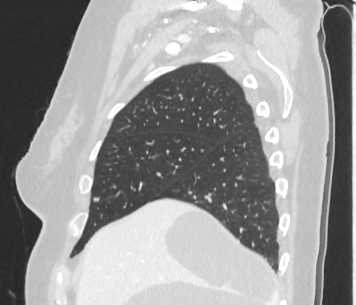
Thoracic CT, sagittal reformatted image, lung window (level -500, width 1500 HU).
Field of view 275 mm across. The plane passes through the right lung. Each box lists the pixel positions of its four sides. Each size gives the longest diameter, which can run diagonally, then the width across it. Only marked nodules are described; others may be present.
On this image: A pulmonary nodule is seen in the right lower zone, anteriorly; it measures about 6 by 4 mm on this plane. Position: left=93, top=196, right=99, bottom=200.